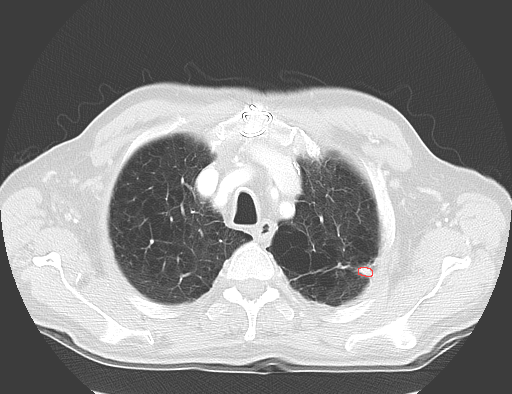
Thoracic CT, contrast-enhanced, transverse slice at the level of the upper lung zones, lung window (level -600, width 1600 HU).
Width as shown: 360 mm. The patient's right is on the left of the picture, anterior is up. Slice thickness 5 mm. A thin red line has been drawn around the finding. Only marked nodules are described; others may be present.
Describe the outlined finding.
This slice shows a solid nodule of about 9 by 6 mm in the left upper lung, posteriorly.